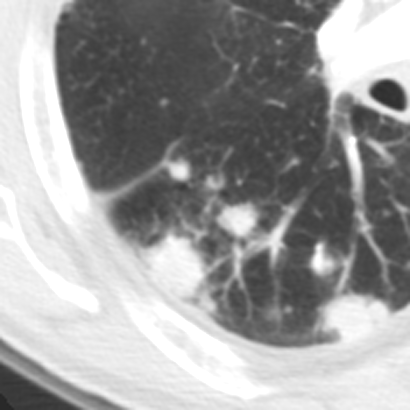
Thoracic CT, magnified axial image, lung window (level -550, width 1400 HU).
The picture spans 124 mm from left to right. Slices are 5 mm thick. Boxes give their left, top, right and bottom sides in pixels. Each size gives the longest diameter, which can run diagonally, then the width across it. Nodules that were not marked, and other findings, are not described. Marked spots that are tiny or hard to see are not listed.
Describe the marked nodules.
At least six nodules are seen on this slice. (1) Nodule, 0.8 x 0.7 cm, away from the chest wall, within left=168, top=158, right=192, bottom=182. (2) 2.9 x 1.3 cm solid nodule, within left=149, top=235, right=218, bottom=313. (3) Nodule, 1.2 x 1.0 cm, within left=219, top=203, right=258, bottom=234. (4) 0.5 x 0.5 cm nodule, within left=268, top=305, right=281, bottom=320. (5) 0.8 x 0.8 cm nodule, within left=314, top=249, right=339, bottom=274. (6) Nodule, 2.2 x 1.3 cm, within left=317, top=292, right=388, bottom=332.